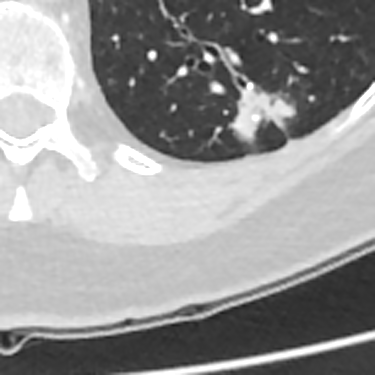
Chest CT, eight enlarged axial slices from top to bottom, lung window.
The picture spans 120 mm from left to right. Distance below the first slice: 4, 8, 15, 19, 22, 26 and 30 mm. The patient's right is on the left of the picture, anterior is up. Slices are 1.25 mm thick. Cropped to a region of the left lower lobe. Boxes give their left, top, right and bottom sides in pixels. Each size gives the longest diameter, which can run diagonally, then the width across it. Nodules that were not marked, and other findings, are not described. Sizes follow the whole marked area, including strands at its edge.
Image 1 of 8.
An irregular nodule or cluster of touching nodules is seen in the left lower lobe; it measures about 2.2 x 1.7 cm on this slice. It is of uniform soft-tissue density and hides the vessels within it. Position: left=230, top=88, right=296, bottom=141.
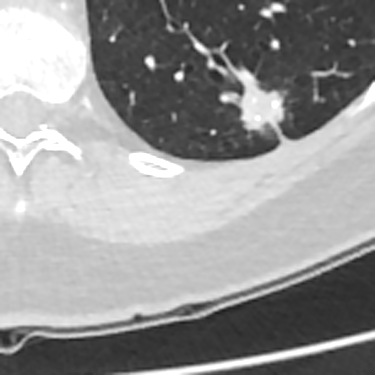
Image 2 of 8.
There is a solid pulmonary nodule in the left lower lobe, measuring about 1.5 x 1.4 cm. It lies within left=243, top=87, right=283, bottom=129.
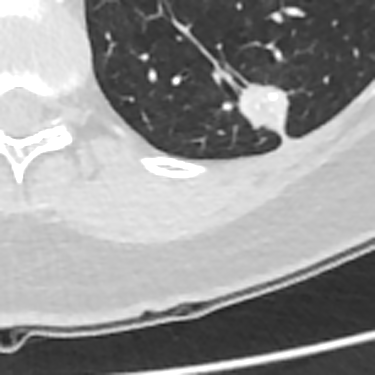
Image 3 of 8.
A solid pulmonary nodule is seen in the left lower lobe; it measures about 1.8 x 1.5 cm on this slice. Position: left=240, top=86, right=291, bottom=134.
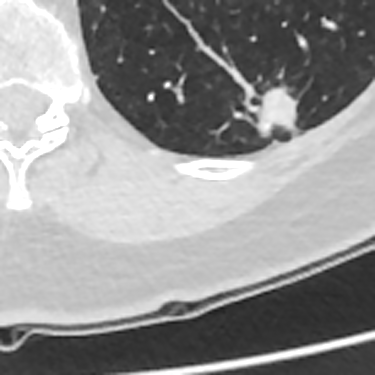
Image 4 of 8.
There is a solid pulmonary nodule in the left lower lobe, measuring about 1.3 x 1.2 cm. Location on the image: left=262, top=91, right=296, bottom=128.
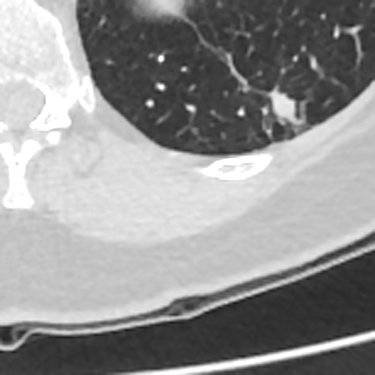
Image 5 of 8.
This slice shows a solid pulmonary nodule of about 1.1 x 0.7 cm in the left lower lobe. Location on the image: left=272, top=93, right=296, bottom=119.
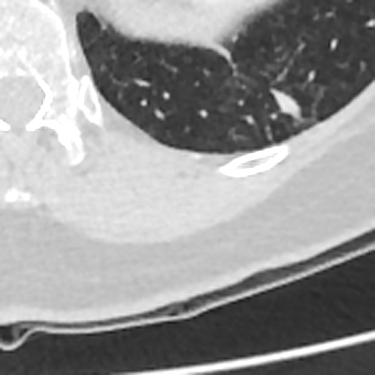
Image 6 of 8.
A solid pulmonary nodule is seen in the left lower lobe; it measures about 1.2 x 0.6 cm on this slice. Its bounding box is left=273, top=91, right=300, bottom=119.
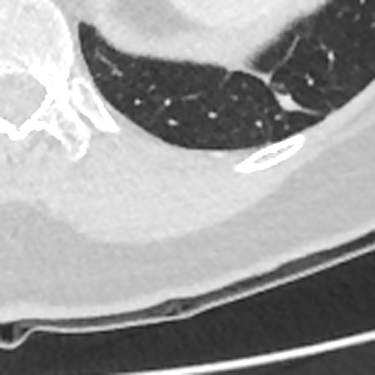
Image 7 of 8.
A solid pulmonary nodule is seen in the left lower lobe; it measures about 0.8 x 0.5 cm on this slice. Position: left=277, top=96, right=298, bottom=112.
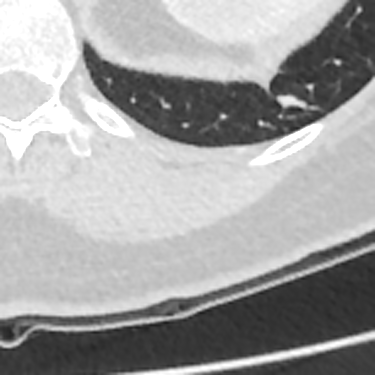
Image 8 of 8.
This slice shows a solid pulmonary nodule of about 0.8 x 0.5 cm in the left lower lobe. Its bounding box is left=280, top=96, right=303, bottom=109.
IMPRESSION: Solid pulmonary nodule in the left lower lobe, up to 2.2 cm on these images.